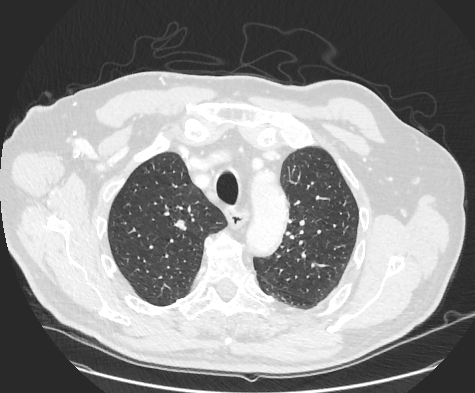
CT of the chest, three axial slices from top to bottom, lung window.
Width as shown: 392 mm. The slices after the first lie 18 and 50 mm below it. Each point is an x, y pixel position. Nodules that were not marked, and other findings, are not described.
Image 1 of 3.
A solid nodule is seen in the right lung, surrounded by aerated lung; it measures about 0.7 x 0.5 cm on this slice. Position: (180, 223).
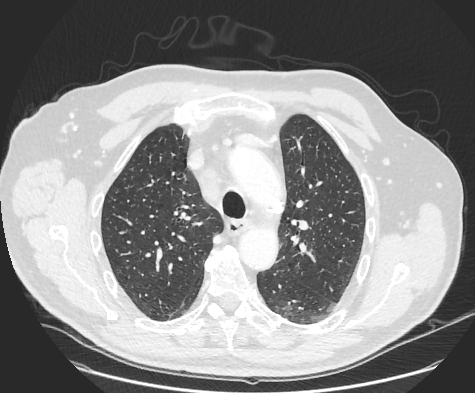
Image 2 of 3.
No nodule is marked on this slice.
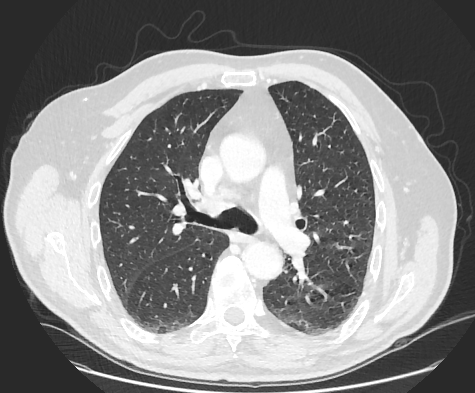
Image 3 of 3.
No nodule is marked on this slice.
Conclusion: Solid nodule in the right lung, up to 0.7 cm on these images.